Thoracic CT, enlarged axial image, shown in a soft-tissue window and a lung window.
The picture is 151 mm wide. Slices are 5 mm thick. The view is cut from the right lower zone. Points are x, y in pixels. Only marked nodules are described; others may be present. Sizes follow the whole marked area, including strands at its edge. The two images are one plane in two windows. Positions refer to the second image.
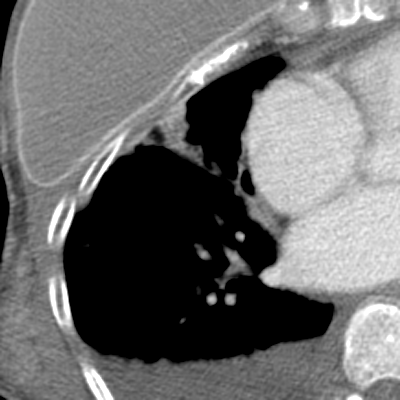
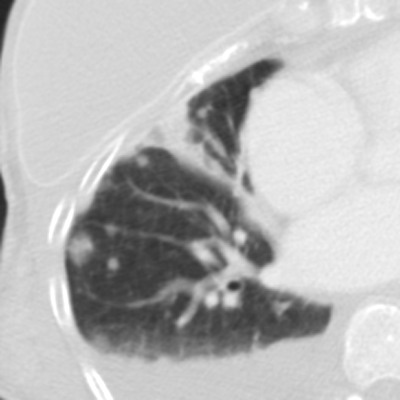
This slice shows at least three lesions. (1) Pulmonary nodule, 14 x 11 mm, in the right lung, abutting the pleura, at (80, 251). (2) 6 mm pulmonary nodule in the right lung, surrounded by aerated lung, at (112, 263). (3) Group of merging nodules or irregular mass, 43 x 30 mm, in the right lower lung, at (174, 135).